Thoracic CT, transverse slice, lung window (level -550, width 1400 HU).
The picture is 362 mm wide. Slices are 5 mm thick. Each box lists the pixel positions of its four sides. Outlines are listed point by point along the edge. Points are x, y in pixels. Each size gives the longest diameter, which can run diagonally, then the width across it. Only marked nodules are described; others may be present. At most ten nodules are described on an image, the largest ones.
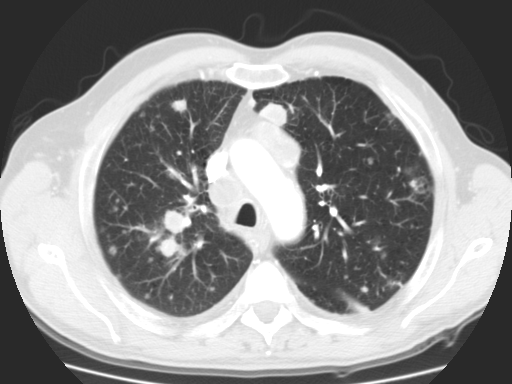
Description: Numerous pulmonary nodules are seen on this slice. (1) Nodule, 6 mm, in the right upper zone, posterior, within left=109, top=247, right=117, bottom=254. (2) 5 mm nodule in the right upper lung, anterior, peripheral, within left=140, top=112, right=146, bottom=118. (3) Nodule, 4 mm, in the right upper zone, posteriorly, close to the pleura, at (146, 296). (4) Nodule, 13 x 11 mm, in the right upper zone, outline (173, 238) (170, 238) (162, 243) (162, 250) (166, 255) (172, 255) (174, 252) (176, 243). (5) 20 x 15 mm nodule in the right upper zone, outline (167, 213) (166, 224) (172, 233) (179, 233) (184, 228) (192, 224) (191, 219) (186, 218) (176, 212) (169, 211). (6) Nodule, 10 x 8 mm, in the right upper zone, anteriorly, outline (185, 100) (176, 102) (173, 105) (177, 111) (182, 112) (187, 108) (187, 103). (7) Nodule, 4 mm, in the right upper lung, posteriorly, at (212, 289). (8) Nodule, 5 mm, in the left upper lung, posteriorly, peripheral, within left=362, top=286, right=368, bottom=292. (9) Nodule, 6 mm, in the left upper lung, surrounded by aerated lung, at (371, 160). (10) Nodule, 7 mm, in the left upper zone, within left=410, top=179, right=418, bottom=188.
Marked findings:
Multiple pulmonary nodules in both lungs, up to 20 mm here.